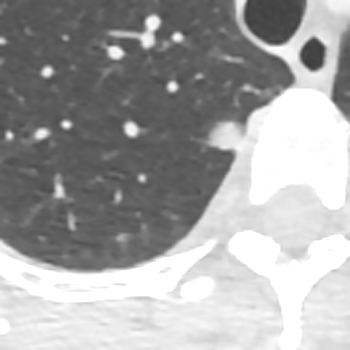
CT of the chest, five magnified axial slices from top to bottom, lung window (level -600, width 1600 HU).
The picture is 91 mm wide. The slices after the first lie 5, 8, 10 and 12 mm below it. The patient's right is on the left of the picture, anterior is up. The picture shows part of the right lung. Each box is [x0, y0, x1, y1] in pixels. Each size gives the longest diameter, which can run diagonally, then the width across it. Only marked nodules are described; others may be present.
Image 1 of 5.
Solid nodule in the right lung, about 9 by 7 mm. This slice passes near its upper edge. Its bounding box is [212, 125, 245, 148].
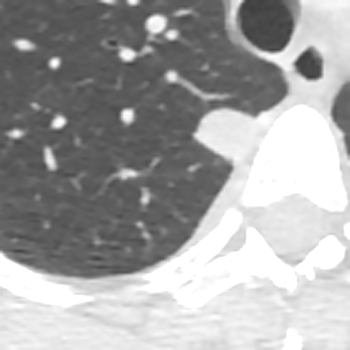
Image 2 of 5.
This slice shows a solid nodule of about 18 by 15 mm in the right lung. Its bounding box is [195, 109, 262, 162].
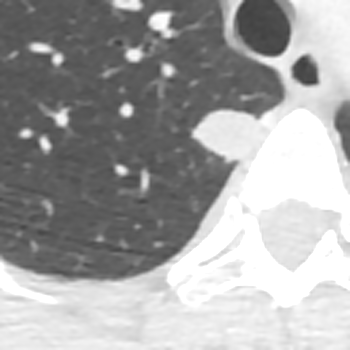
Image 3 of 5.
A solid nodule is seen in the right lung; it measures about 19 by 14 mm on this slice. Its bounding box is [190, 111, 259, 162].
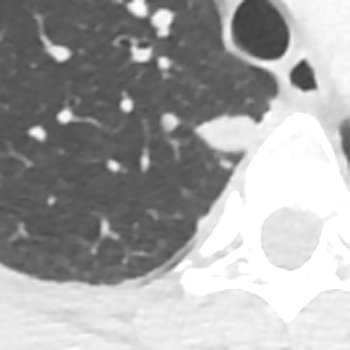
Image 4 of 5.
Two nodules are seen on this slice. (1) 5 mm nodule in the right lung, within [163, 114, 178, 132]. (2) 16 by 10 mm solid nodule in the right lung, within [198, 117, 259, 151].
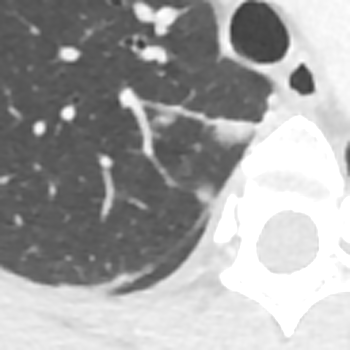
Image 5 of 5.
Three nodules are seen on this slice. (1) Nodule, 5 by 3 mm, in the right lung, within [158, 117, 177, 127]. (2) Solid nodule, 5 mm, in the right lung, within [198, 185, 213, 202]. (3) 11 by 9 mm solid nodule in the right lung, within [217, 119, 257, 148].
Summary: Multiple pulmonary nodules in the right lung.